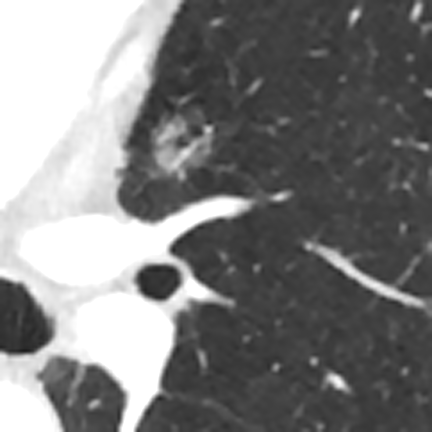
CT of the lungs, magnified axial slice, lung window.
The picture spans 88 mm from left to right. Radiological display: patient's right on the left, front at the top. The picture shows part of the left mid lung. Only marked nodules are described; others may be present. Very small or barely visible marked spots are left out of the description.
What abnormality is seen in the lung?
A subsolid lung nodule is seen in the left mid zone; it measures about 11 x 9 mm on this slice. It is larger on the slices below.